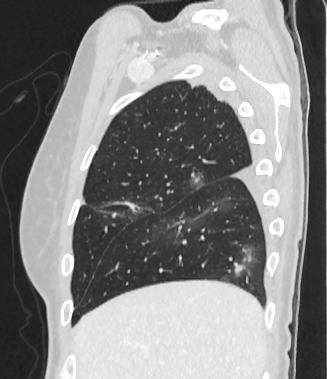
Thoracic CT, contrast-enhanced, sagittal reformatted image, lung window.
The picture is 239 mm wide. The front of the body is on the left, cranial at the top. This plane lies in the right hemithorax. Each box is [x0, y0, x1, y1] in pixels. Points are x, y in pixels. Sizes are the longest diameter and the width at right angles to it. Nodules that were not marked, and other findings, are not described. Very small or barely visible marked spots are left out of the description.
This plane shows at least two nodules. (1) Solid pulmonary nodule, 0.8 x 0.5 cm, in the right basal zone, posteriorly, within [235, 266, 242, 276]. (2) Solid pulmonary nodule, 0.5 x 0.4 cm, in the right basal zone, posterior, at (250, 258).